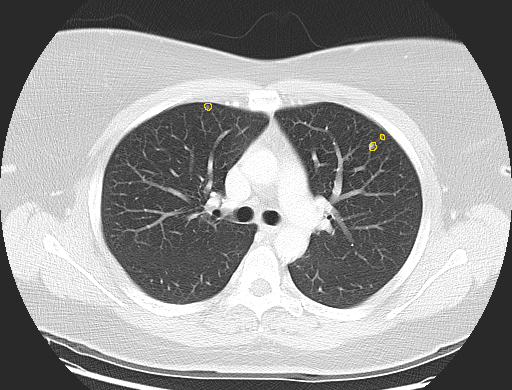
CT of the lungs, axial slice, lung window (level -550, width 1400 HU).
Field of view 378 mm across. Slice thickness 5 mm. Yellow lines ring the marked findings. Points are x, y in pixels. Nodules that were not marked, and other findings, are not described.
- Findings: There are three pulmonary nodules on this slice. (1) 4 mm pulmonary nodule in the right lung, anterior, against the costal pleura, at (208, 106). (2) Pulmonary nodule, 5 mm, in the left mid zone, anteriorly, at (372, 146). (3) Pulmonary nodule, 3 mm, in the left mid lung, anterior, at (382, 136).
- Impression: Three pulmonary nodules in both lungs, the largest 5 mm on this slice.